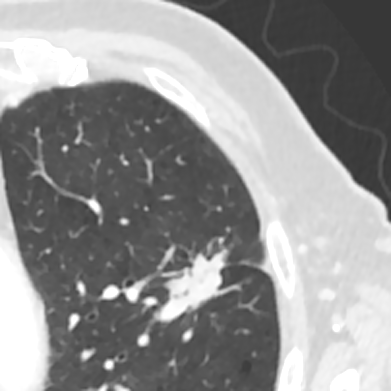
CT of the chest, eight magnified axial slices from top to bottom, lung window (level -600, width 1500 HU).
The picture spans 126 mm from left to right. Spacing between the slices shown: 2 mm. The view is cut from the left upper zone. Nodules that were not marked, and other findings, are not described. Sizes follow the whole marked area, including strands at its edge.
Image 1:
There is an irregularly shaped solid nodule in the left upper lung, measuring about 2.8 x 1.3 cm.
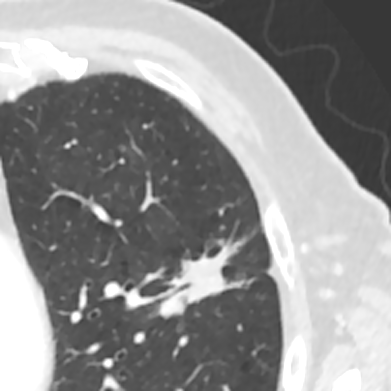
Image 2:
There is an irregular solid nodule in the left upper zone, measuring about 2.1 x 1.5 cm.
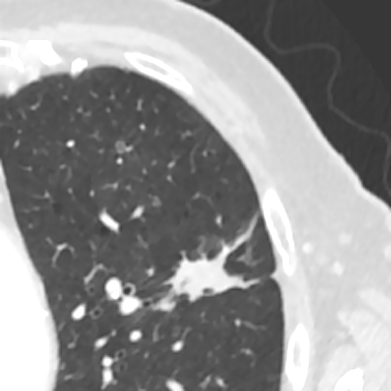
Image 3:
A solid nodule is seen in the upper zone of the left lung; it measures about 2.3 x 1.8 cm on this slice. It is of uniform soft-tissue density and hides the vessels within it.
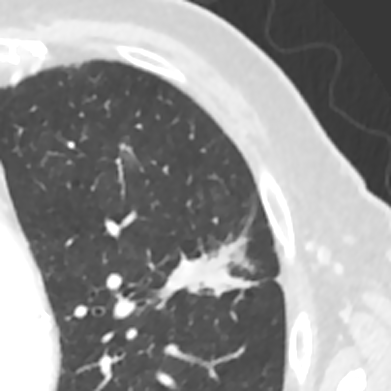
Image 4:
There is a lobulated or irregular solid nodule in the upper zone of the left lung, measuring about 2.7 x 1.9 cm.
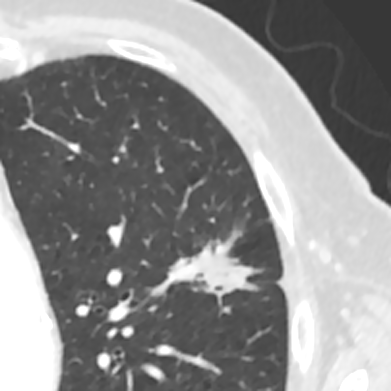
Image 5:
Irregular solid nodule in the upper zone of the left lung, about 2.5 x 1.4 cm.
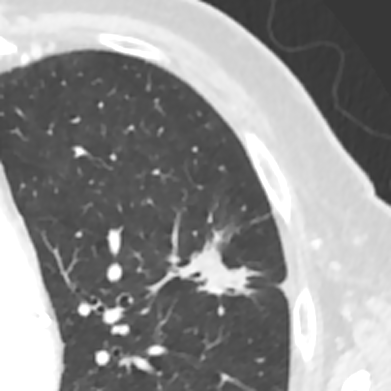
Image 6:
Irregular solid nodule in the left upper zone, about 2.2 x 1.4 cm.
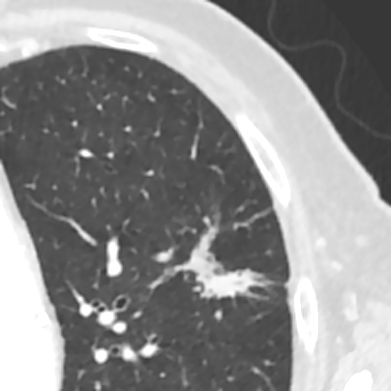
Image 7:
A solid nodule is seen in the left upper zone; it measures about 2.3 x 1.2 cm on this slice.
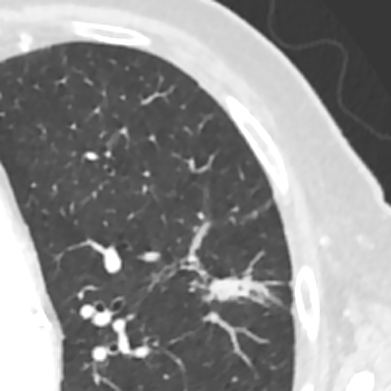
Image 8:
There is a solid nodule in the left upper lung, measuring about 1.6 x 0.6 cm.
Summary: Solid nodule in the upper zone of the left lung, up to 2.8 cm on these images.